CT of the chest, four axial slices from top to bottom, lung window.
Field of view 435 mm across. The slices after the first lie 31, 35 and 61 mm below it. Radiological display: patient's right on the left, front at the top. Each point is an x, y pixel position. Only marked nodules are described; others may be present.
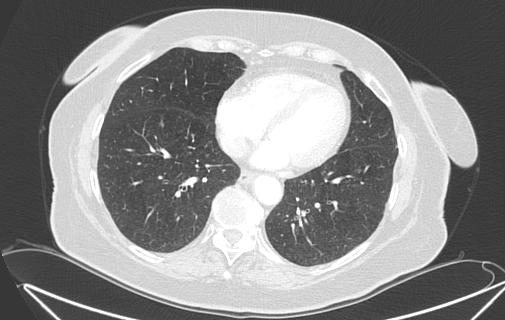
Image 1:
No nodule is marked on this slice.
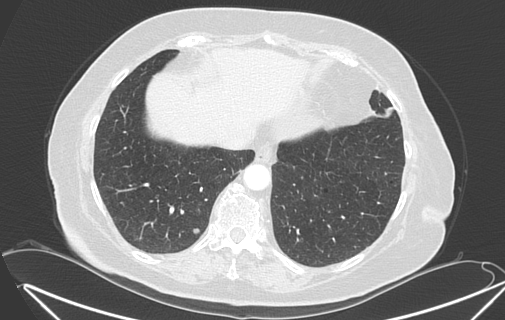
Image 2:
There is a nodule in the lower zone of the right lung, posteriorly, measuring about 0.6 x 0.5 cm. It lies at (196, 231).
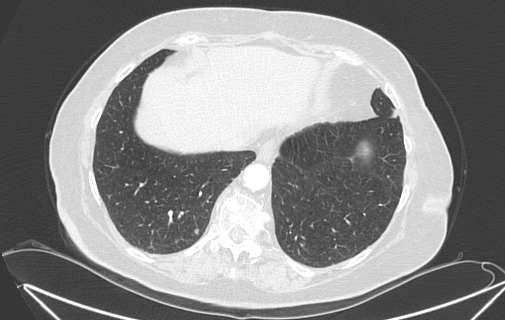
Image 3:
The nodule measures about 0.5 x 0.5 cm here. It lies at (196, 232).
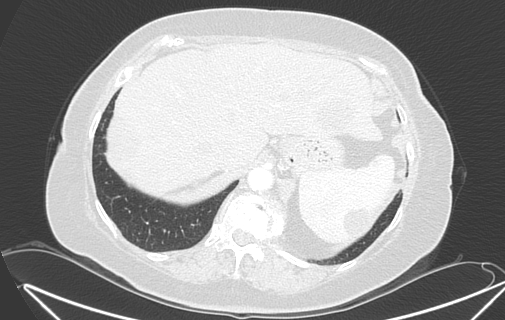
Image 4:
No marked nodule on this slice.
Conclusion: Nodule in the right lower lung, up to 0.6 cm on these images.